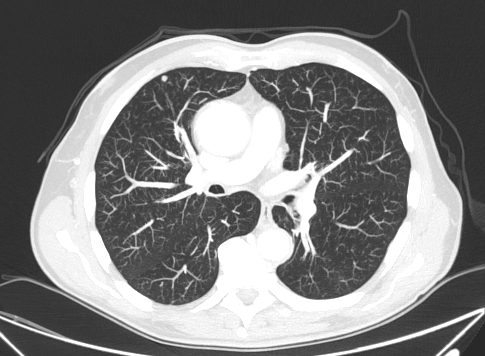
Chest CT, contrast-enhanced, axial maximum intensity projection, 9 mm slab, lung window settings.
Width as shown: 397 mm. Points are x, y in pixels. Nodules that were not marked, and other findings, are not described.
There is a lung nodule in the right mid lung, anteriorly, measuring about 7 mm. It lies at (164, 78).